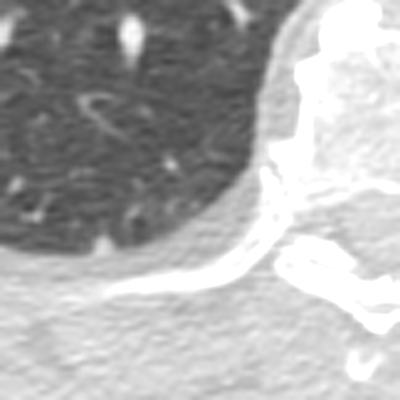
CT of the lungs, magnified transverse slice, lung window settings.
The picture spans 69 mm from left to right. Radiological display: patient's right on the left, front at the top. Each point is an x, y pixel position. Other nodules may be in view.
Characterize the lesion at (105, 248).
Nodule in the lung, in contact with the chest wall pleura, about 5 mm.